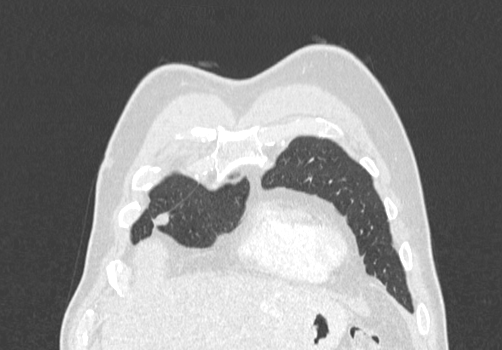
Chest CT, coronal reformatted image, lung window.
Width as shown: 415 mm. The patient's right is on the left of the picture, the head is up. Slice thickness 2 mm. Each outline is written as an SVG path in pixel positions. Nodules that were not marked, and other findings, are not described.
- Findings: A solid nodule is seen in the lower zone of the right lung; it measures about 14 x 12 mm on this plane.
- Appearance: It is dense throughout, with no ground-glass part.
- Position: M154 219L155 224H167L169 218L167 213H159L156 216V218Z.
- Impression: Solid nodule in the right lower lung, 14 mm.